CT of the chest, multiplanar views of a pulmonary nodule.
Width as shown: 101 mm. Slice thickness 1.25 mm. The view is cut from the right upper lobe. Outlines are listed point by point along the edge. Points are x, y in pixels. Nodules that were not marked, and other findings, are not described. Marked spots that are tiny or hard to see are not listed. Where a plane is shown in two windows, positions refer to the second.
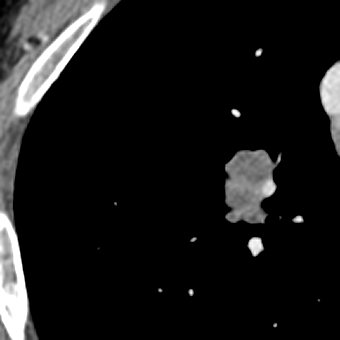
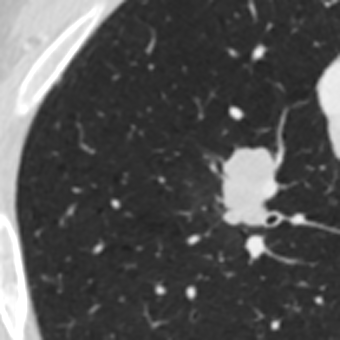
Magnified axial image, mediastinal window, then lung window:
Solid pulmonary nodule in the right upper lobe, away from the chest wall, about 23 x 17 mm. On the soft-tissue window it remains visible, about 40 HU. Its edge follows 239,149 224,172 224,200 244,221 263,223 268,218 263,201 275,194 273,164 265,151.
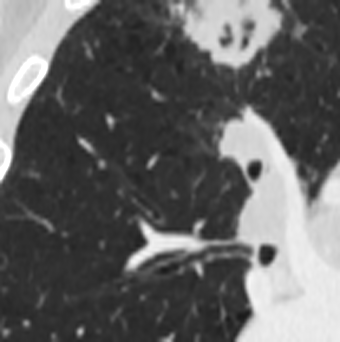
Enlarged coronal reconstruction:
This plane shows a solid pulmonary nodule of about 17 x 16 mm in the right upper lobe. Its outline runs through 269,124 259,118 251,122 230,123 220,145 223,155 231,155 235,159 270,159.
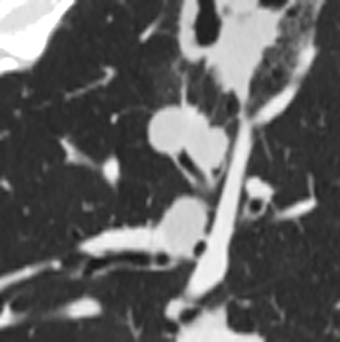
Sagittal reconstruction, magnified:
There is a solid pulmonary nodule in the right upper lobe, measuring about 25 x 15 mm. Its edge follows 156,115 151,125 151,140 155,147 184,147 198,164 223,163 225,141 219,131 211,131 205,122 195,122 185,110 162,110.
IMPRESSION: Solid pulmonary nodule in the right upper lobe. It measures 23 x 17 mm on its widest slice and 16 mm from top to bottom, volume about 2.8 mL.